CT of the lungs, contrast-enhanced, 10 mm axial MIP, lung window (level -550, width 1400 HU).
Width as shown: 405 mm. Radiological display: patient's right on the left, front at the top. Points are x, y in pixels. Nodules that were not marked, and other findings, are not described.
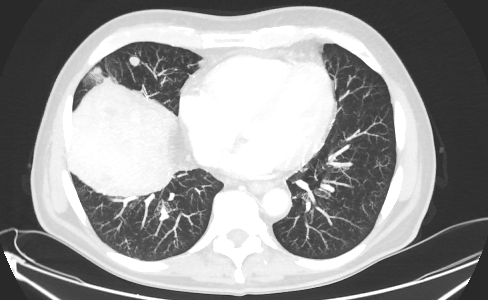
Solid nodule in the lower zone of the right lung, anterior, about 0.9 x 0.8 cm. It lies at (135, 61).